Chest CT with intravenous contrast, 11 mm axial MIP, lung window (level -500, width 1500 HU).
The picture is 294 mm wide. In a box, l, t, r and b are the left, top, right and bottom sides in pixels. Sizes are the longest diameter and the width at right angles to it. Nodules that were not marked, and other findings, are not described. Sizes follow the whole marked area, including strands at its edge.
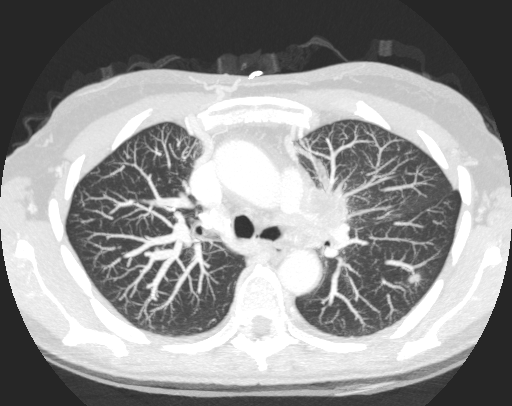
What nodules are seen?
There are two pulmonary lesions on this projection. (1) 48 x 42 mm solid mass in the left upper zone, within l=271, t=165, r=347, b=246. (2) Nodule, 7 x 5 mm, in the left lung, posterior, within l=411, t=273, r=419, b=281.